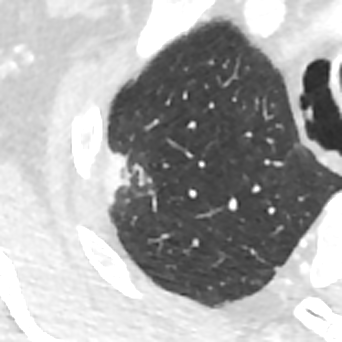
Chest CT, series of six magnified axial images, cranial to caudal, lung window (level -550, width 1400 HU).
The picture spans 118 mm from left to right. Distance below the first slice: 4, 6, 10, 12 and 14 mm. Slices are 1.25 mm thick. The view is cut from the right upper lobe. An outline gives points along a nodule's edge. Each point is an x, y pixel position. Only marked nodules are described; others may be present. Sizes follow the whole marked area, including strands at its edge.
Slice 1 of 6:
Solid nodule in the right upper lobe, about 20 x 9 mm. Outline: 108,149 108,157 113,164 106,171 106,190 110,205 113,206 114,192 119,187 129,186 131,175 127,166 129,153 113,154.
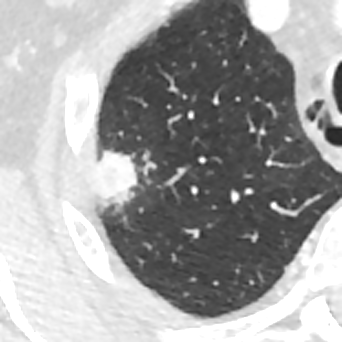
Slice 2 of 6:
A solid nodule is seen in the right upper lobe; it measures about 23 x 18 mm on this slice. It is of uniform soft-tissue density and hides the vessels within it. Its edge follows 123,152 107,150 106,157 88,173 102,214 109,206 110,196 120,204 136,196 129,192 138,179 136,167.
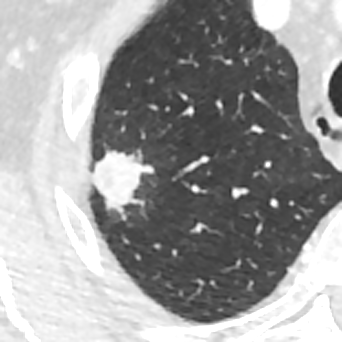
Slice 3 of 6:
A lobulated or irregular solid nodule is seen in the right upper lobe; it measures about 25 x 22 mm on this slice. Its edge follows 109,150 106,159 95,164 93,182 106,197 108,210 116,209 124,222 127,204 144,204 134,197 138,173 155,170 137,163 131,154.
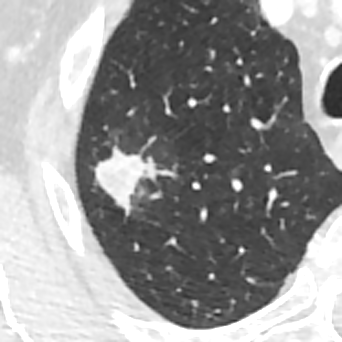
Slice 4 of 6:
There is an irregular solid nodule in the right upper lobe, measuring about 28 x 24 mm. Outline: 115,147 112,158 101,163 95,175 117,206 123,206 129,216 129,197 142,178 155,182 158,173 167,178 175,175 158,170 153,159 145,162.
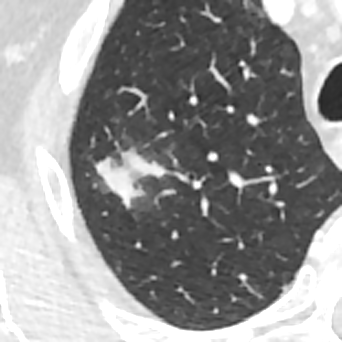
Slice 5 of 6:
There is an irregularly shaped solid nodule in the right upper lobe, measuring about 24 x 21 mm. Its outline runs through 135,148 124,153 121,168 111,157 97,166 126,208 131,198 147,194 141,185 134,190 137,178 161,178 167,172 155,161 144,161.
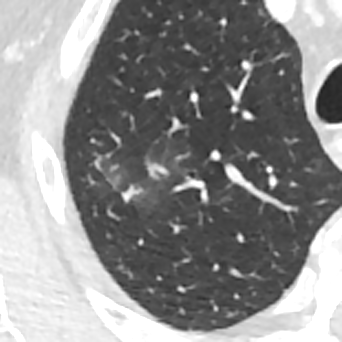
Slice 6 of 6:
Solid nodule in the right upper lobe, about 10 x 6 mm. Outline: 146,158 144,164 153,180 160,179 156,171 166,176 169,174 168,170.
Summary: Solid nodule in the right upper lobe, up to 28 mm on these images.